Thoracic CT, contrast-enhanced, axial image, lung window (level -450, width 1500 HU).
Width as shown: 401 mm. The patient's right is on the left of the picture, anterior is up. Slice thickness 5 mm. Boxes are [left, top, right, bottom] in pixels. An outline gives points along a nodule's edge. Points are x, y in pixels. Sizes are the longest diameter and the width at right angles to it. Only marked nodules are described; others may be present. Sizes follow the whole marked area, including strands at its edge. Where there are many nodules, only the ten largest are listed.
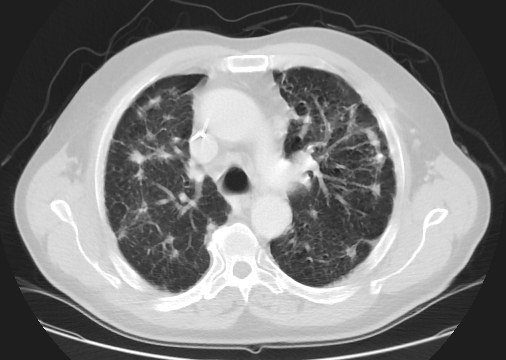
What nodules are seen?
Numerous pulmonary lesions are seen on this slice. (1) 12 x 8 mm nodule in the right lung, within [117, 227, 126, 239]. (2) 29 x 16 mm cluster of touching nodules or irregular nodule in the right lung, outline 136,148 128,157 133,159 139,166 139,171 135,176 141,184 143,177 143,170 139,166 148,158 145,158. (3) 12 x 6 mm lesion in the right lung, within [146, 130, 156, 143]. (4) Nodule, 14 x 8 mm, in the right upper zone, anteriorly, peripheral, within [147, 97, 161, 107]. (5) Cluster of touching nodules or irregular nodule, 16 x 11 mm, in the right lung, within [152, 146, 171, 159]. (6) Cluster of touching nodules or irregular nodule, 10 x 8 mm, in the upper zone of the right lung, posteriorly, away from the chest wall, within [163, 235, 173, 246]. (7) Nodule, 21 x 9 mm, in the right upper zone, posterior, abutting the mediastinal or hilar structures, within [202, 219, 217, 244]. (8) 12 x 8 mm nodule in the left upper zone, posteriorly, within [346, 245, 358, 257]. (9) 32 x 10 mm band-like opacity in the left lung, anterior, outline 362,129 365,132 369,143 377,151 376,159 378,165 384,159 384,155 380,152 379,139 374,132. (10) Nodule, 12 x 7 mm, in the left upper lung, against the costal pleura, within [371, 182, 379, 196].